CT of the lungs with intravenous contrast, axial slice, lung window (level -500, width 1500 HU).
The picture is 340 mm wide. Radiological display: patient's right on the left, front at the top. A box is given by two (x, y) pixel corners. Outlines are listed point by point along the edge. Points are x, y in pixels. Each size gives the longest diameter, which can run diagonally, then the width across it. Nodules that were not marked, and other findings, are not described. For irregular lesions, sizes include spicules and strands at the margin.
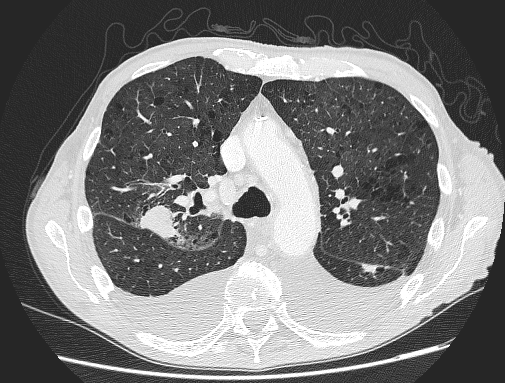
This slice shows two pulmonary lesions. (1) 34 x 21 mm solid mass in the right upper lobe, outline (141, 218) (141, 228) (155, 231) (166, 240) (169, 240) (172, 237) (176, 237) (177, 245) (183, 244) (183, 238) (180, 236) (178, 231) (174, 227) (173, 215) (166, 207) (153, 207). (2) Solid nodule, 20 x 7 mm, in the left lung, posterior, close to the pleura, within (361, 263)-(390, 273).